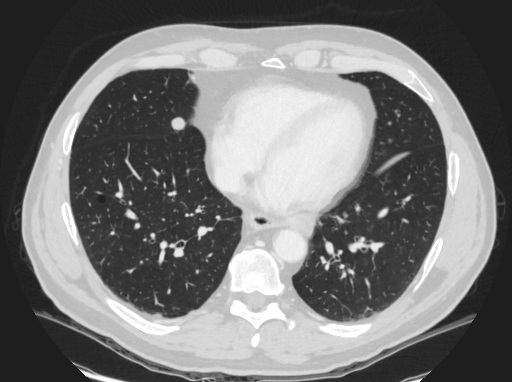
Chest CT, contrast-enhanced, whole-chest slice followed by magnified views.
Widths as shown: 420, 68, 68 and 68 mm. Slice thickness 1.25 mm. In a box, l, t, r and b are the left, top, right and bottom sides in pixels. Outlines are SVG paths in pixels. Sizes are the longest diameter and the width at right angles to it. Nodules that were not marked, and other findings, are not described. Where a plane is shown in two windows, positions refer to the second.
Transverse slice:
Rounded solid nodule in the right lower lung, anteriorly, about 10 x 9 mm. Position: l=172, t=118, r=184, b=128.
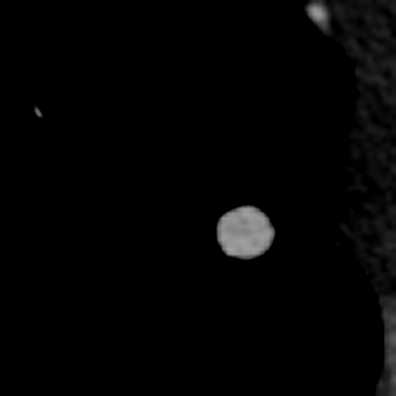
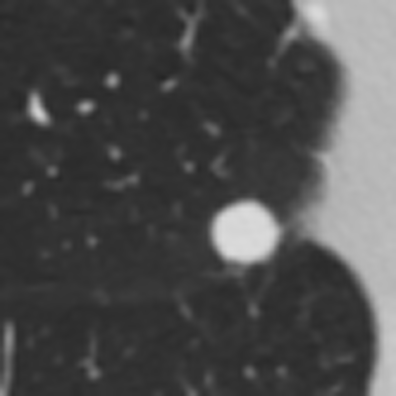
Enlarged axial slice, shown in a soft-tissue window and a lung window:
There is a solid nodule in the lung, measuring about 10 x 9 mm. Its edge follows M222 215L215 235L229 255L257 257L270 246L275 230L257 207L242 205Z.
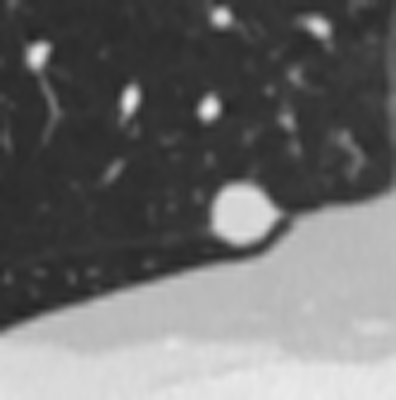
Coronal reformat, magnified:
There is a rounded solid nodule in the lung, measuring about 10 x 9 mm. Its edge follows M228 189L216 205V223L237 246H249L265 236L272 209L252 189Z.
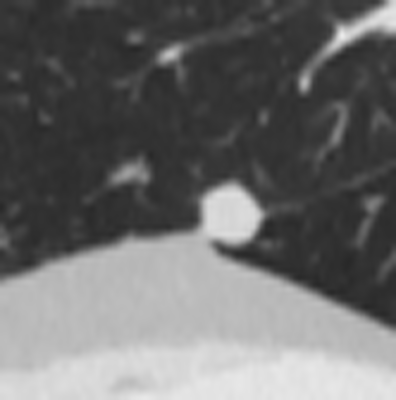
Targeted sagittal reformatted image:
This plane shows a solid nodule of about 11 x 9 mm in the lung. Outline: M219 189L206 200V228L232 246H244L255 212L240 190Z.
IMPRESSION: Solid nodule in the lower zone of the right lung. It has a volume of about 470 mm³ and a craniocaudal extent of 10 mm.